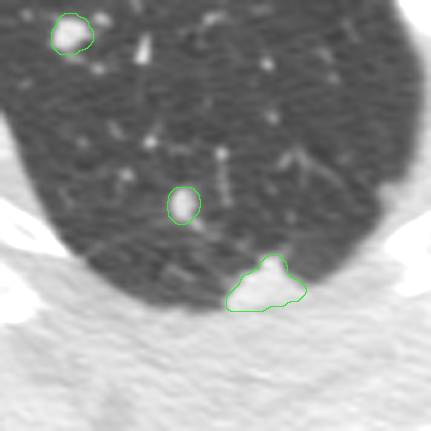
Chest CT, magnified axial slice, lung window (level -600, width 1600 HU).
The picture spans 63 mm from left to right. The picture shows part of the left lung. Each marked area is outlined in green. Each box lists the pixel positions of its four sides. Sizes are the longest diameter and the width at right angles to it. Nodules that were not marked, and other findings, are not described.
On this image: This slice shows three pulmonary nodules. (1) Lung nodule, 6 mm, in the left lung, within left=53, top=15, right=91, bottom=52. (2) Solid lung nodule, 5 mm, in the left lung, within left=169, top=189, right=198, bottom=222. (3) Solid lung nodule, 11 by 7 mm, in the left lung, within left=228, top=257, right=304, bottom=309.
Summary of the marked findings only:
Three pulmonary nodules, the largest 11 mm on this slice.